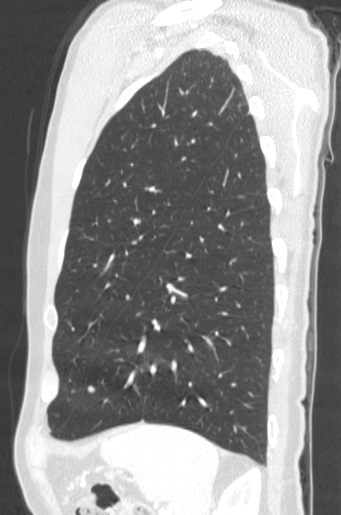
CT of the chest, sagittal reformatted image, lung window settings.
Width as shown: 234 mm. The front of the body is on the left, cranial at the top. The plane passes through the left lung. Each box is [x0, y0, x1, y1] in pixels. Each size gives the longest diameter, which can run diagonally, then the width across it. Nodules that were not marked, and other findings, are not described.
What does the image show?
A lung nodule is seen in the left lower zone, anteriorly; it measures about 0.5 x 0.5 cm on this plane.
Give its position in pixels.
Its bounding box is [88, 386, 94, 392].